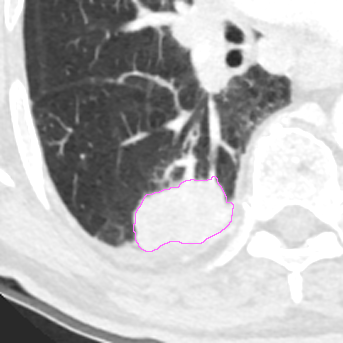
Thoracic CT, axial slice, magnified, lung window (level -550, width 1400 HU).
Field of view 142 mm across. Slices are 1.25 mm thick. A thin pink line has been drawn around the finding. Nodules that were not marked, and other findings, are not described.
{"findings": "There is a solid mass in the lung, measuring about 42 x 25 mm.", "appearance": "It is of uniform soft-tissue density and hides the vessels within it."}